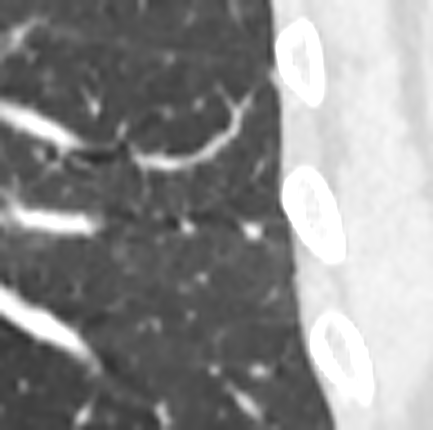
Thoracic CT, enlarged coronal reconstruction, lung window (level -550, width 1400 HU).
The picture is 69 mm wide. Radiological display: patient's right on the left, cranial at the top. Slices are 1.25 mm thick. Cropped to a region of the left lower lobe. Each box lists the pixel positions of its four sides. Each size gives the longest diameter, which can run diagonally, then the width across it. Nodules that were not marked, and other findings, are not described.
- Findings: A pulmonary nodule is seen in the left lower lobe; it measures about 4 mm on this plane.
- Position: left=245, top=224, right=266, bottom=242.